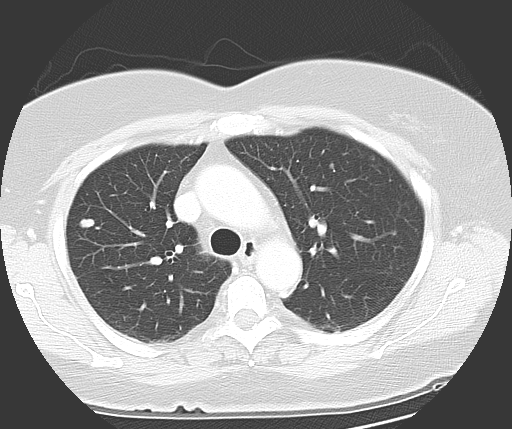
CT of the chest, an overview slice, then enlarged views.
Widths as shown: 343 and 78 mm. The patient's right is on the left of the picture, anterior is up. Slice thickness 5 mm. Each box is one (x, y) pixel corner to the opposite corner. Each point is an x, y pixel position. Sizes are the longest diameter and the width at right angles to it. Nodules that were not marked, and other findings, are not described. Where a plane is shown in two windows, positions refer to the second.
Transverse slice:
This slice shows two pulmonary nodules. (1) 0.9 x 0.7 cm nodule in the right upper lobe, close to the pleura, within (81, 219) to (94, 228). (2) 0.5 x 0.4 cm nodule in the upper zone of the left lung, anterior, surrounded by aerated lung, at (332, 166).
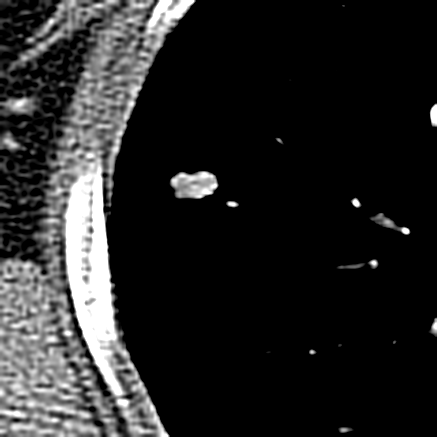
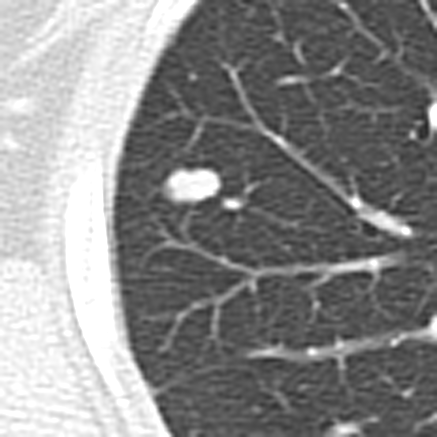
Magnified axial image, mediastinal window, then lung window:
Oval nodule in the right upper lobe, close to the pleura, about 0.9 x 0.7 cm. It lies about 9 mm from the chest wall pleura. It lies within (170, 170) to (221, 206).
Conclusion: Multiple pulmonary nodules in both lungs.